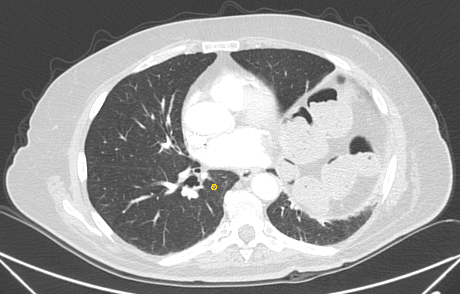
CT of the lungs, contrast-enhanced, axial slice, lung window.
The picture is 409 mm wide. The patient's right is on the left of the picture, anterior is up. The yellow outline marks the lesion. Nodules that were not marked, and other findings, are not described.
Findings: This slice shows a lung nodule of about 4 mm in the right lung.